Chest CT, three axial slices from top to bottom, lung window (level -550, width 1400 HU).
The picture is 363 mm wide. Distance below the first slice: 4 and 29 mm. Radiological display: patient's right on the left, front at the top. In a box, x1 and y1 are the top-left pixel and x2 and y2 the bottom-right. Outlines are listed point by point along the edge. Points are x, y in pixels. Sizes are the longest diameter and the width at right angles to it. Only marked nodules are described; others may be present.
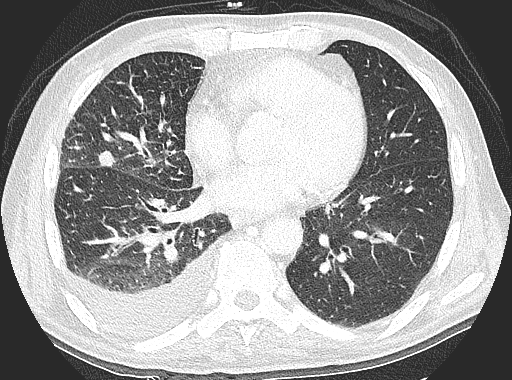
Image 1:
Solid nodule in the right lung, surrounded by aerated lung, about 1.1 x 1.0 cm. It is dense throughout, with no ground-glass part. Outline: 109,152 101,153 99,158 102,165 111,165 114,161.
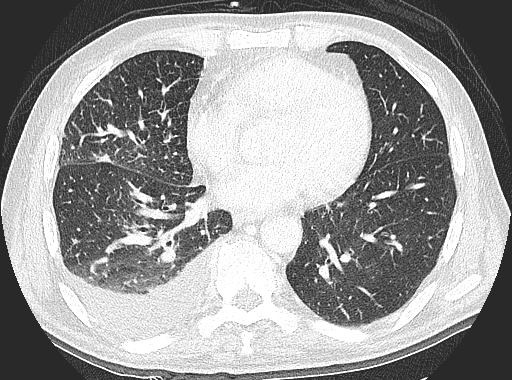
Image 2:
It measures about 1.0 x 0.6 cm on this slice. Location on the image: x1=97 y1=155 x2=110 y2=162.
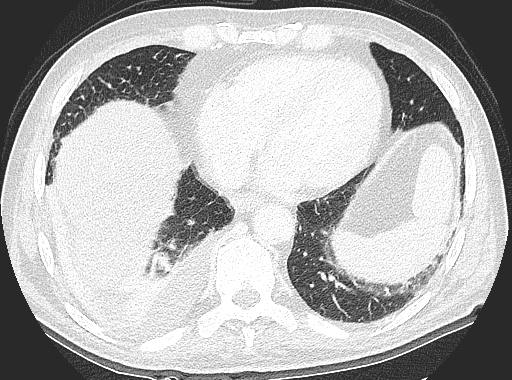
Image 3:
No nodule is marked on this slice.
Conclusion: Solid nodule in the right lung, up to 1.1 cm on these images.